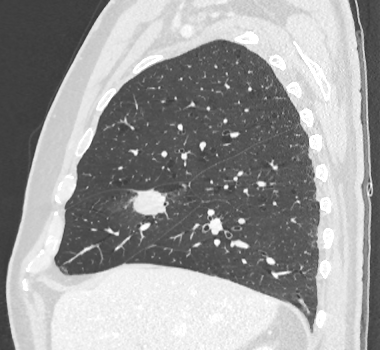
Thoracic CT, contrast-enhanced, sagittal reformatted image, lung window.
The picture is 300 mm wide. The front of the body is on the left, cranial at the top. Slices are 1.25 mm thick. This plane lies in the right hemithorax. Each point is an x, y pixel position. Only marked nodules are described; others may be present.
{"findings": "This plane shows a solid lung mass of about 30 by 22 mm in the right lung.", "appearance": "It is dense throughout, with no ground-glass part.", "position": "(146, 202)."}